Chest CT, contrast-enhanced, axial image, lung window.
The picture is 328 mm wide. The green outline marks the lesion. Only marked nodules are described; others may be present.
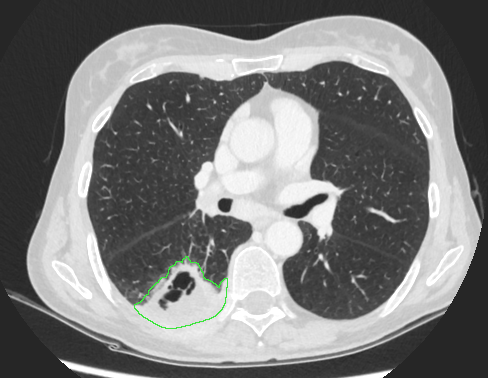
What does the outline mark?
A cavitating mass is seen in the right mid lung, posterior; it measures about 6.4 x 4.4 cm on this slice.
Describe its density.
There is cavitation within it.